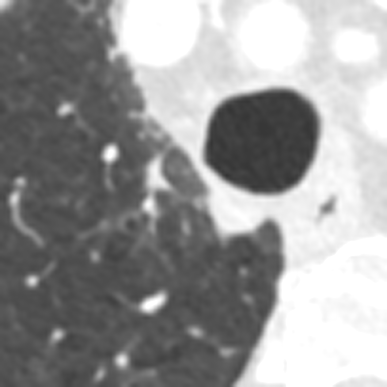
Chest CT, axial slice, magnified, lung window.
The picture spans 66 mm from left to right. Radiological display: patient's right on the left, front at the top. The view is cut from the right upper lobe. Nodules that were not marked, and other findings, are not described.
{"findings": "There is a solid nodule in the right upper lobe, abutting the mediastinal or hilar structures, measuring about 1.1 x 0.7 cm.", "appearance": "It is of uniform soft-tissue density and hides the vessels within it.", "impression": "1.1 cm solid nodule in the right upper lobe."}